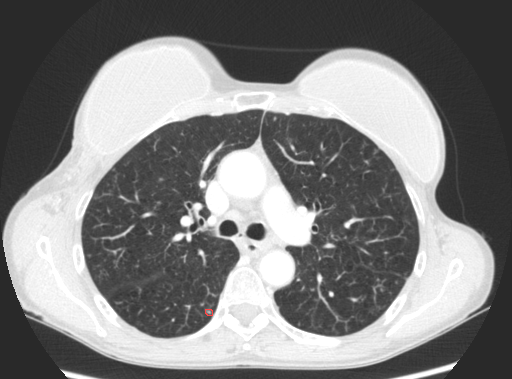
Chest CT with intravenous contrast, transverse slice, lung window.
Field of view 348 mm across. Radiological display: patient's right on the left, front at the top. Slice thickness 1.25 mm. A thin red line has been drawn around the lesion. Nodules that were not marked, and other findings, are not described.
On this image: This slice shows a lung nodule of about 4 mm in the right lung, posterior.
Impression: Right lung: lung nodule, 4 mm.